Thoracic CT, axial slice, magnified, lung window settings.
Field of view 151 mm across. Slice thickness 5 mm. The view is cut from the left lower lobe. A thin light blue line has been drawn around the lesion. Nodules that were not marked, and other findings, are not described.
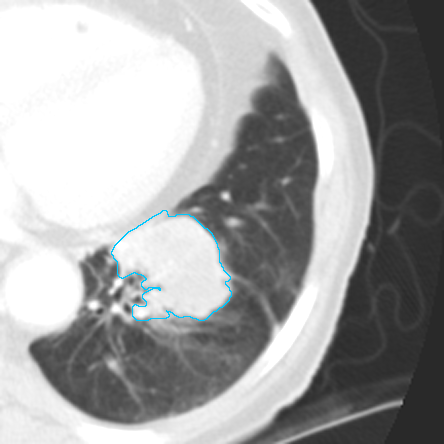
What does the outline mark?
A solid lung mass is seen in the left lower lobe; it measures about 4.2 x 3.9 cm on this slice.